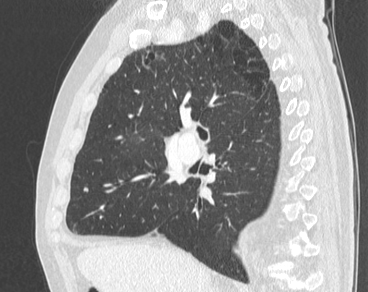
CT of the chest, sagittal reformat, lung window settings.
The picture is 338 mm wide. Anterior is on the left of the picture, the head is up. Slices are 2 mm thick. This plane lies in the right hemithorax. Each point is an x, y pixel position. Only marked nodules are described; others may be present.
A lung nodule is seen in the right lower zone, anterior; it measures about 6 mm on this plane. It lies at (86, 189).